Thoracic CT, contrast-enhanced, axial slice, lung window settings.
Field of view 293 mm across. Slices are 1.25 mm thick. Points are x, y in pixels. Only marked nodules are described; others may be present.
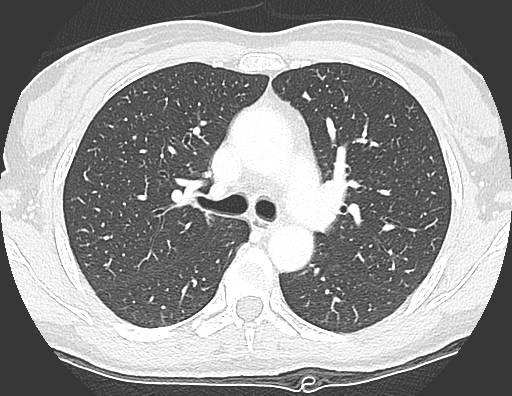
- Findings: A nodule is seen in the right lung, anterior, surrounded by aerated lung; it measures about 3 mm on this slice.
- Position: It lies at (134, 137).
- Impression: Nodule in the right lung, mean diameter 3 mm.